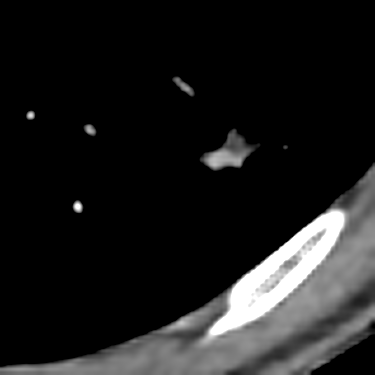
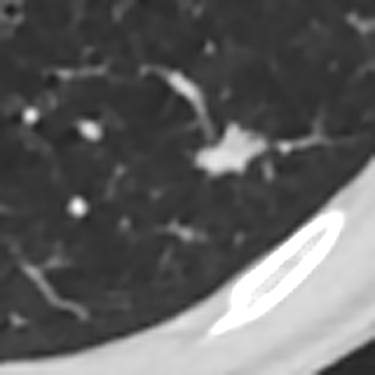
CT of the chest, magnified axial image, mediastinal window, then lung window.
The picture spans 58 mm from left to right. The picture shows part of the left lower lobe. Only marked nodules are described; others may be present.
Findings: Nodule in the left lower lobe, about 1.2 x 0.9 cm.
Summary: Left lower lobe: nodule, 1.2 cm.